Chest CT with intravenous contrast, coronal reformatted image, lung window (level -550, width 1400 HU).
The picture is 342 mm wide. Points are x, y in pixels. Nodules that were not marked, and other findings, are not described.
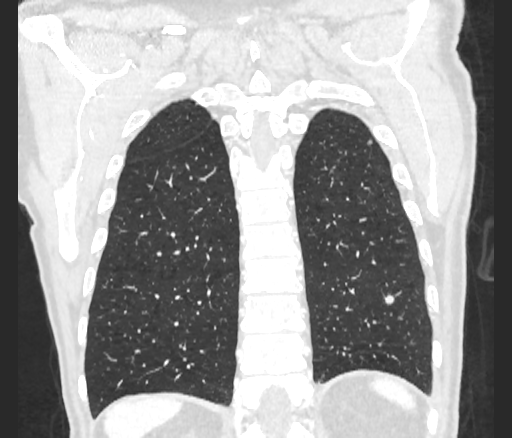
On this image: A solid nodule is seen in the left lower zone; it measures about 6 by 4 mm on this plane. Position: (390, 299).